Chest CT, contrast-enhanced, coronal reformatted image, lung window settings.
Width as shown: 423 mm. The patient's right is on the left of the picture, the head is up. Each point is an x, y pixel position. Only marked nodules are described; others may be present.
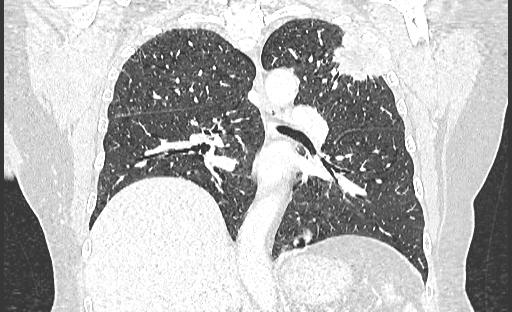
{"findings": "There is a solid mass in the upper zone of the left lung, measuring about 46 by 31 mm.", "position": "(353, 60)."}